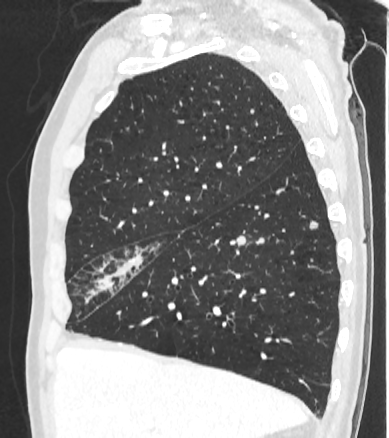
Thoracic CT, sagittal reformat, lung window.
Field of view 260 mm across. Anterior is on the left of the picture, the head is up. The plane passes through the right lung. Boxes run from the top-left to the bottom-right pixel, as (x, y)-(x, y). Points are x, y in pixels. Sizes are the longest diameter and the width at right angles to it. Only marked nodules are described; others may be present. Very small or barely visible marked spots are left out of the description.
On this image: At least two nodules are seen on this plane. (1) Solid pulmonary nodule, 6 mm, in the right lung, within (238, 236)-(246, 244). (2) Pulmonary nodule, 3 mm, in the upper zone of the right lung, posteriorly, at (251, 110).
Impression: Multiple pulmonary nodules, up to 6 mm here.